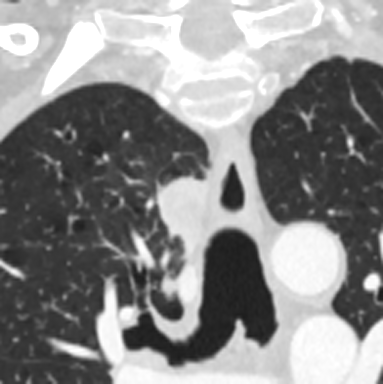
CT of the lungs, coronal reformatted image, magnified, lung window settings.
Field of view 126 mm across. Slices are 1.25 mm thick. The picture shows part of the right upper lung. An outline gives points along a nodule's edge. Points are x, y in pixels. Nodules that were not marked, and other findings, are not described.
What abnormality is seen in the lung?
There is a solid nodule in the right upper lung, measuring about 23 x 17 mm.
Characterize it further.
It is dense throughout, with no ground-glass part.
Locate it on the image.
Its outline runs through (173, 180) (160, 194) (162, 215) (171, 229) (182, 234) (188, 245) (193, 246) (200, 233) (202, 212) (206, 208) (206, 183) (199, 180).